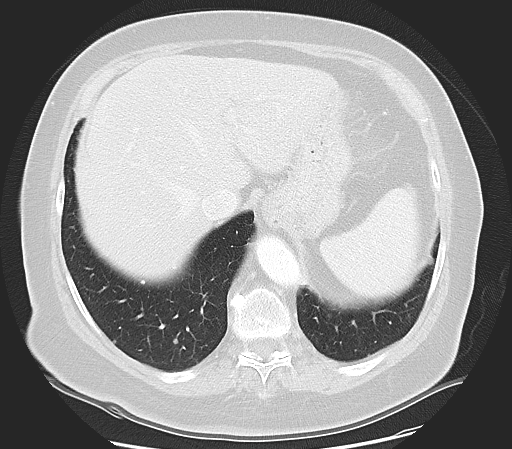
CT of the chest, contrast-enhanced, axial slice, lung window settings.
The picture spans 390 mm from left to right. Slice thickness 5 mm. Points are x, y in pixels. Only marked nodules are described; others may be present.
Description: Two nodules are seen on this slice. (1) 3 mm nodule in the basal zone of the right lung, posterior, abutting the pleura, at (115, 341). (2) Nodule, 5 mm, in the right basal lung, posterior, away from the chest wall, at (175, 342).
Conclusion: Two pulmonary nodules in the right lung, the largest 5 mm on this slice.